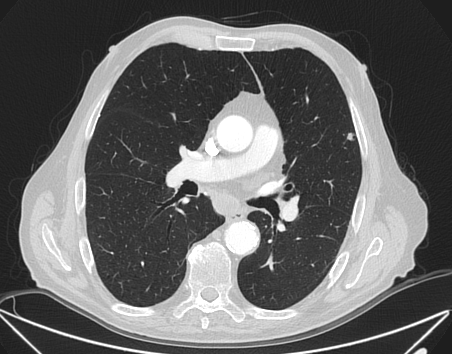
CT of the chest, contrast-enhanced, axial image, lung window (level -450, width 1500 HU).
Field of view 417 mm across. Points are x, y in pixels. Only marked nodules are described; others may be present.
Findings: There is a solid pulmonary nodule in the mid zone of the left lung, measuring about 6 mm. It lies at (350, 136).